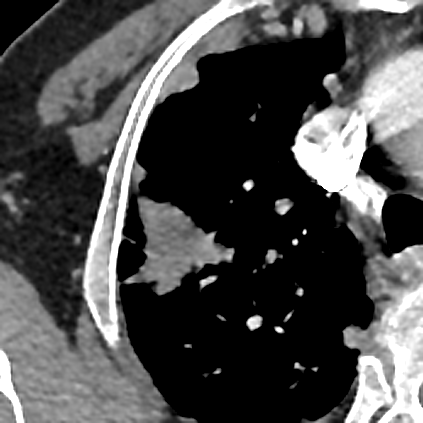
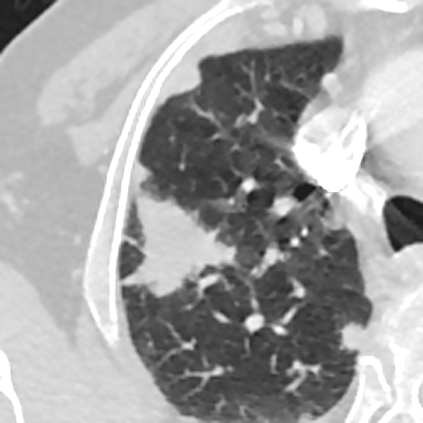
Chest CT, multiplanar views of a mass.
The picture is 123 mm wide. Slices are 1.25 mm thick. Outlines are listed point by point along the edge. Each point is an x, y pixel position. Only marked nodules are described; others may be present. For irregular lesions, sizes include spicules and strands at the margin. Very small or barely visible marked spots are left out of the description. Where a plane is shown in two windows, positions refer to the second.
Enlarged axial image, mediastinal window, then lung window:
At least two lesions are seen on this slice. (1) 40 x 31 mm irregular mass or group of merging nodules, outline 141,166 134,206 144,255 122,284 166,300 206,268 233,265 239,249 221,242 219,233 174,198 144,190 141,184 151,173. (2) 9 x 6 mm solid nodule, outline 350,323 342,334 342,342 348,351 357,351 365,330 358,323.
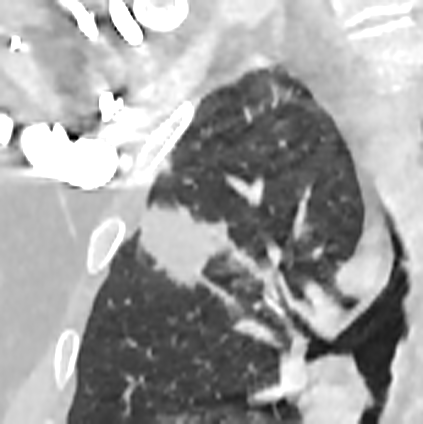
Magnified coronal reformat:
There is an irregularly shaped solid mass in the lung, measuring about 32 x 22 mm. Its edge follows 140,224 137,239 144,255 164,277 178,282 207,281 206,272 219,252 244,255 227,227 198,223 189,206 173,210 153,206.
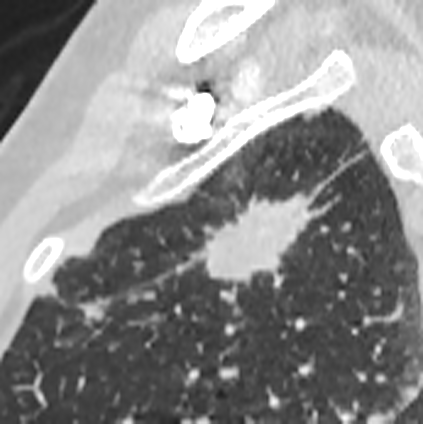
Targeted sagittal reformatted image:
There is a solid mass in the lung, measuring about 41 x 22 mm. Its edge follows 313,190 290,193 286,201 250,202 193,248 191,259 201,260 214,277 244,282 258,269 281,269 284,253 294,251 311,229.
IMPRESSION: These slices show multiple lesions.